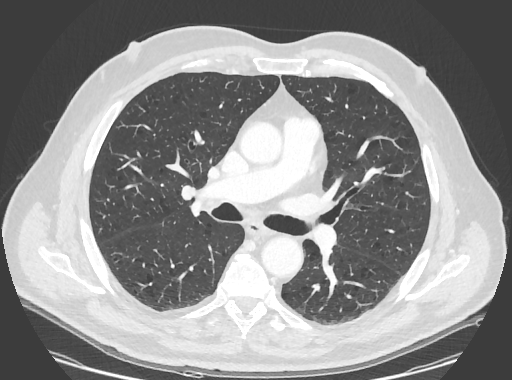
CT of the lungs with intravenous contrast, series of six axial images, cranial to caudal, lung window.
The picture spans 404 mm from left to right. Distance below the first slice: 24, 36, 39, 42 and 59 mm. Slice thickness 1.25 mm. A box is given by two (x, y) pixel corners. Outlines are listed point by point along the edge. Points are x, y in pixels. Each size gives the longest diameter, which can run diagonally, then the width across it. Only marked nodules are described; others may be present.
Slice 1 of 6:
No nodule is marked on this slice.
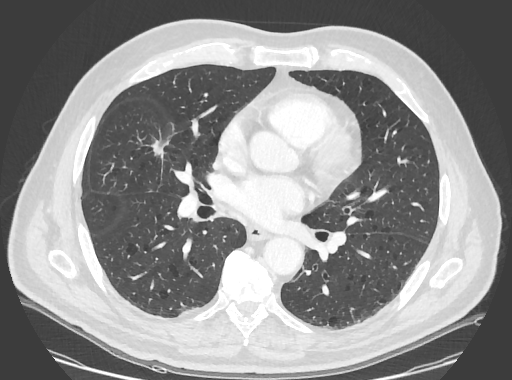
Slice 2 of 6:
Solid mass in the right lung, about 16 by 12 mm. This slice passes near its upper edge. It lies within (152, 140)-(168, 156).
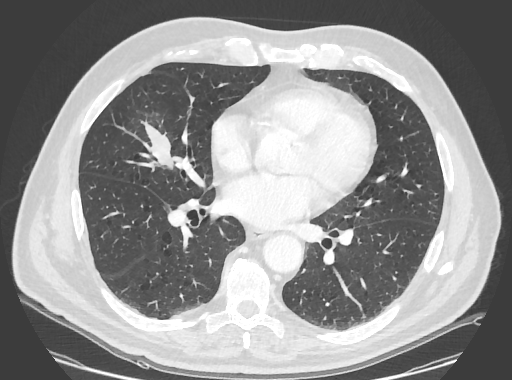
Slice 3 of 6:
The mass measures about 46 by 17 mm here. Its edge follows (141, 121) (150, 138) (152, 144) (151, 147) (152, 153) (160, 163) (171, 170) (173, 167) (173, 163) (170, 155) (171, 145) (167, 137) (145, 120).
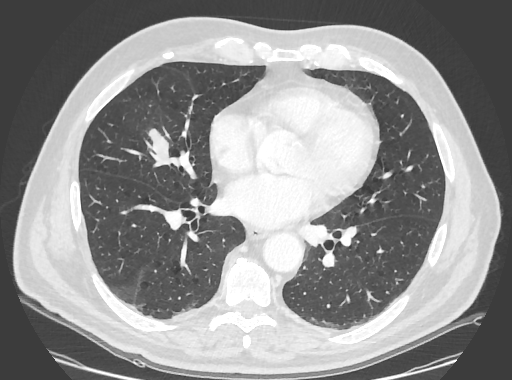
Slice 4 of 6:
About 31 by 13 mm here. Position: (149, 128)-(170, 163).
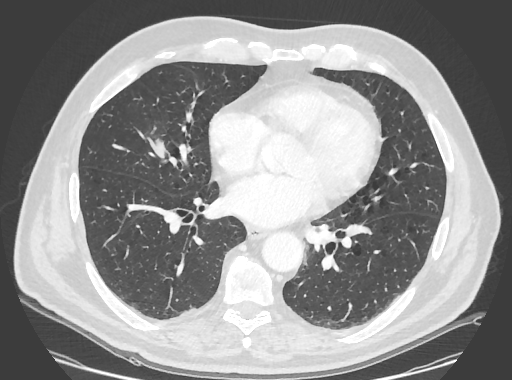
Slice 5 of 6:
The mass measures about 14 by 6 mm here. It is larger on the slices above. Position: (157, 139)-(165, 155).
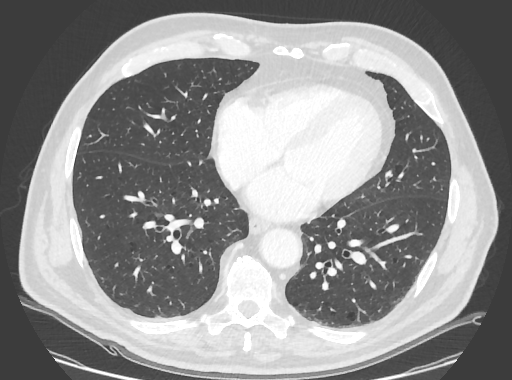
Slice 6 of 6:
No marked nodule on this slice.
Conclusion: Solid mass in the right lung, up to 46 mm on these images.